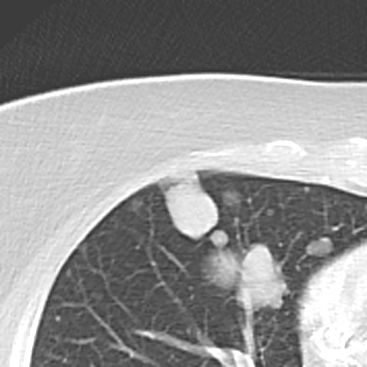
Chest CT, magnified transverse slice, lung window settings.
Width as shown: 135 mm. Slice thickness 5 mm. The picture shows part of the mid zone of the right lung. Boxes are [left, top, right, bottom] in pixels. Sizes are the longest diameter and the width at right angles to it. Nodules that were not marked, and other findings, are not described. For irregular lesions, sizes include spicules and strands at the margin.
On this image: This slice shows at least three lesions. (1) Solid pulmonary nodule, 25 x 19 mm, in the mid zone of the right lung, subpleural, within [162, 176, 217, 237]. (2) Irregular mass or group of merging nodules, 37 x 24 mm, in the mid zone of the right lung, subpleural, within [205, 232, 291, 310]. (3) Pulmonary nodule, 8 x 6 mm, in the right lung, within [309, 241, 329, 258].
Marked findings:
Multiple pulmonary lesions, up to 37 mm here.